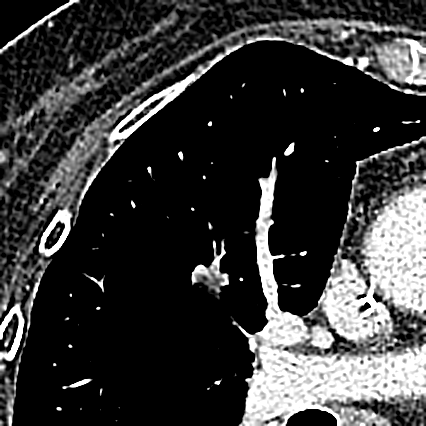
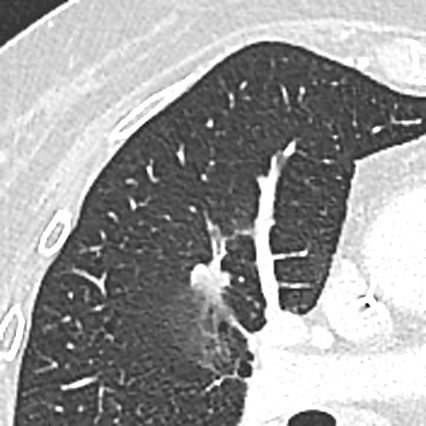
Chest CT, transverse slice, magnified, shown in a soft-tissue window and a lung window.
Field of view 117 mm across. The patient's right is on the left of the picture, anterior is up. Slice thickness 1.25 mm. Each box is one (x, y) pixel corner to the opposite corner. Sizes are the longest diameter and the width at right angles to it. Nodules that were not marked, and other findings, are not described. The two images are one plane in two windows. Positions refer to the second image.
Description: There is a solid nodule in the lung, away from the chest wall, measuring about 1.4 x 1.1 cm. It is of soft-tissue attenuation, about 90 HU. Position: (191, 259) to (231, 308).
Summary: Solid nodule in the lung, 1.4 cm.